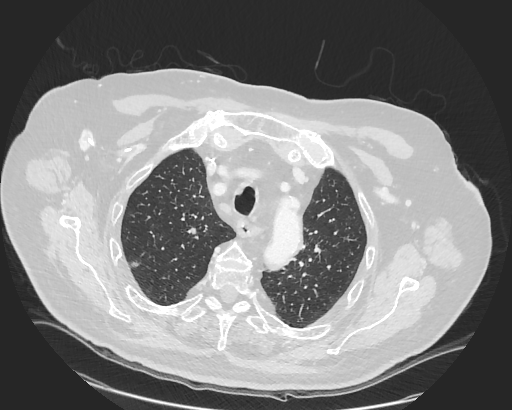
CT of the chest, axial image, lung window (level -500, width 1500 HU).
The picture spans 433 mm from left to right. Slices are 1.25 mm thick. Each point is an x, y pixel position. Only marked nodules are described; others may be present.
FINDINGS: A nodule is seen in the right upper zone, posteriorly, peripheral; it measures about 0.5 x 0.4 cm on this slice. Distance to the pleura is about 2 mm. Position: (134, 264).
Conclusion: Right upper zone: nodule, 0.5 cm in average diameter.